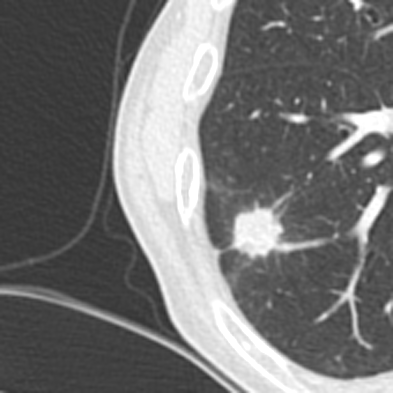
CT of the lungs, magnified axial image, lung window (level -600, width 1500 HU).
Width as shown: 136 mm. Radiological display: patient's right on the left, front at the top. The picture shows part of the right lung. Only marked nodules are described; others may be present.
Solid lung nodule in the right lung, about 2.0 x 1.9 cm.